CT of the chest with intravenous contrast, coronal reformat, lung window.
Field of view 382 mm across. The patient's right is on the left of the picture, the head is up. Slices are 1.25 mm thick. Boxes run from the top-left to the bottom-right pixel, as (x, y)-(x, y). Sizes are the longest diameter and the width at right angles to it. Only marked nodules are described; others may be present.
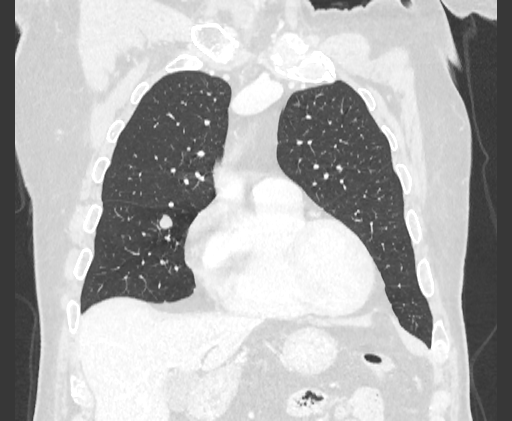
On this image: Round solid nodule in the right mid zone, about 11 by 10 mm. It is dense throughout, with no ground-glass part. Its bounding box is (160, 215)-(172, 227).
Impression: Solid nodule in the right mid lung, 11 mm.